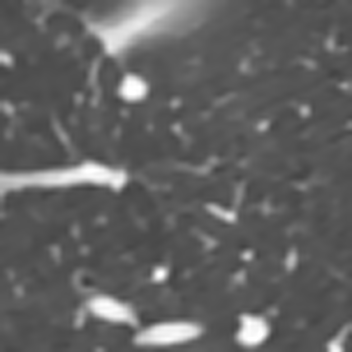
CT of the chest, magnified axial slice, lung window.
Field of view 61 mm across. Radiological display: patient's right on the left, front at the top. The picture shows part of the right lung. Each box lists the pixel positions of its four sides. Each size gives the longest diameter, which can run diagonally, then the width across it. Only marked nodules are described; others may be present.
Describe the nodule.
Solid nodule in the right lung, away from the chest wall, about 6 mm.
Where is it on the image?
It lies within left=116, top=74, right=147, bottom=101.